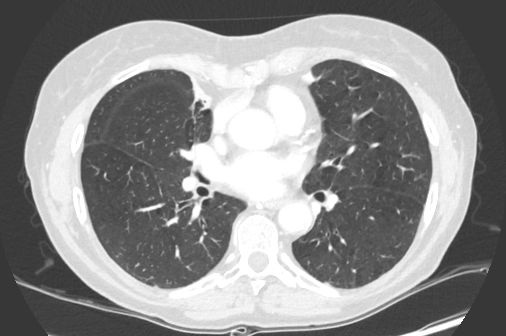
Thoracic CT with intravenous contrast, four axial slices from top to bottom, lung window (level -600, width 1500 HU).
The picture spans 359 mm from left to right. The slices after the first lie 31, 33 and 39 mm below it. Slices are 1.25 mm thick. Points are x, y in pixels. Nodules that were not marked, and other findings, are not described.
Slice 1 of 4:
No nodule is marked on this slice.
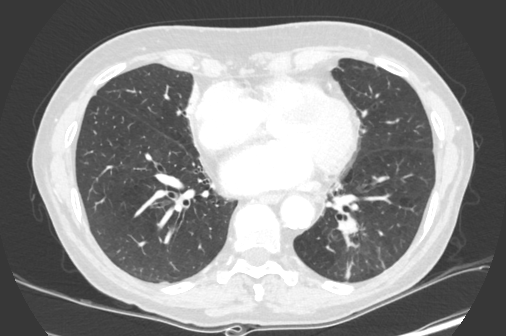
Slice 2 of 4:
There is a solid nodule in the left lower zone, posteriorly, measuring about 1.4 x 1.2 cm. It lies at (351, 225).
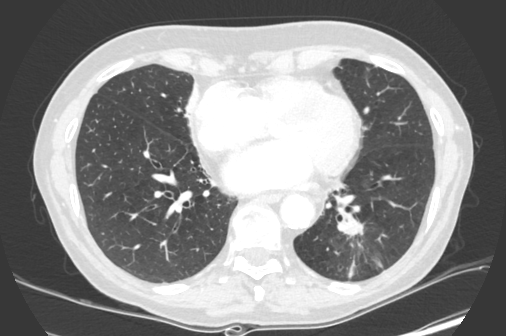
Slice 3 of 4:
The nodule measures about 1.5 x 1.4 cm here. It lies at (356, 227).
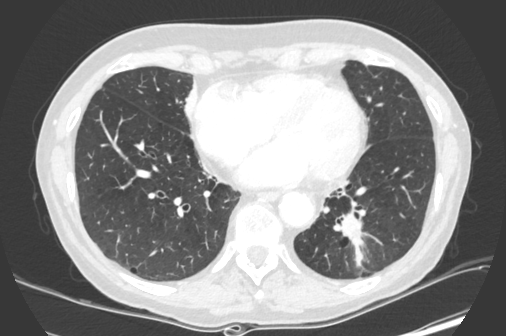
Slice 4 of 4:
It measures about 2.6 x 1.6 cm on this slice. Location on the image: (351, 228).
Impression: Solid nodule in the lower zone of the left lung, up to 2.6 cm on these images.